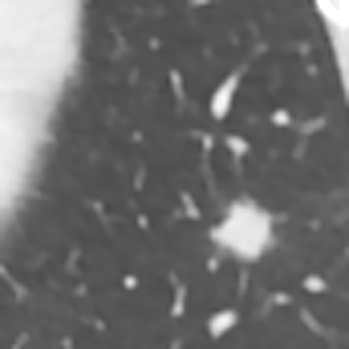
Thoracic CT, targeted axial image, lung window (level -600, width 1600 HU).
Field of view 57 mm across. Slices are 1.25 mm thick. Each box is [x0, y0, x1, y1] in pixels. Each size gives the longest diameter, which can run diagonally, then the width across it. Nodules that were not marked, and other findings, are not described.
This slice shows a solid nodule of about 0.8 x 0.8 cm in the lung. It is larger on the slices above. Position: [227, 207, 271, 255].